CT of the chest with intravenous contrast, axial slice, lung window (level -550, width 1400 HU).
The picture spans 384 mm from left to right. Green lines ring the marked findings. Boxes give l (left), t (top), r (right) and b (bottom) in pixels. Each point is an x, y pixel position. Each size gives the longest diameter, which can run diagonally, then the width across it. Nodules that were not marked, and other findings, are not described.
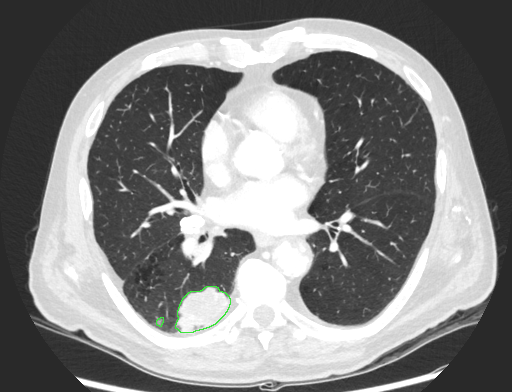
There are two pulmonary lesions on this slice. (1) Nodule, 6 x 4 mm, in the right lung, posteriorly, close to the pleura, at (159, 322). (2) 45 x 29 mm solid mass in the mid zone of the right lung, posteriorly, within l=176, t=287, r=229, b=331.